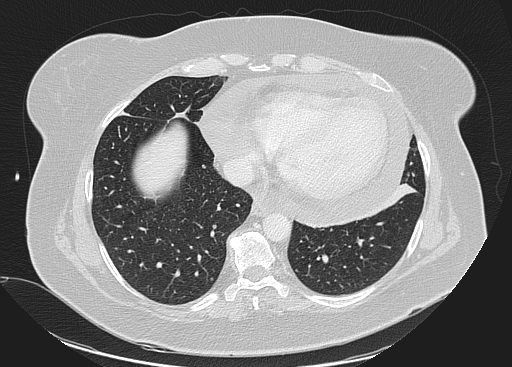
Chest CT, transverse slice, lung window.
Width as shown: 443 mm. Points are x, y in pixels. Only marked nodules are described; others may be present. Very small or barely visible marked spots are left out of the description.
Findings: A lung nodule is seen in the left lower lung, posteriorly; it measures about 3 mm on this slice. It lies at (296, 270).